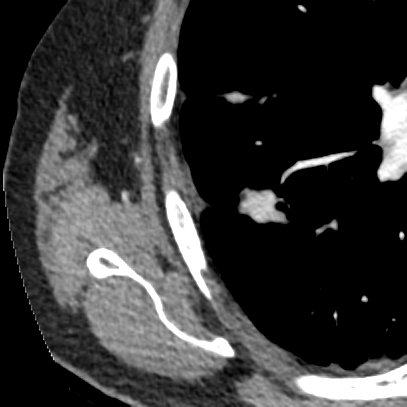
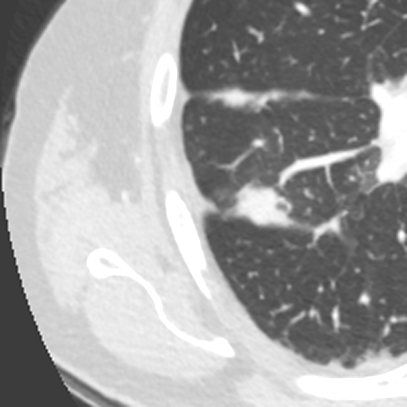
Chest CT, magnified axial slice, shown in a soft-tissue window and a lung window.
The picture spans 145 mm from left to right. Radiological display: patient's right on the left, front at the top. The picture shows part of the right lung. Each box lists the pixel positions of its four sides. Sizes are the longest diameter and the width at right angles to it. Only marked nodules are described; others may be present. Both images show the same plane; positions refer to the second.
This slice shows two pulmonary nodules. (1) Solid nodule, 11 by 7 mm, in the right lung, subpleural, within left=225, top=92, right=254, bottom=109. (2) 23 by 16 mm solid nodule in the right lung, peripheral, within left=233, top=184, right=292, bottom=226.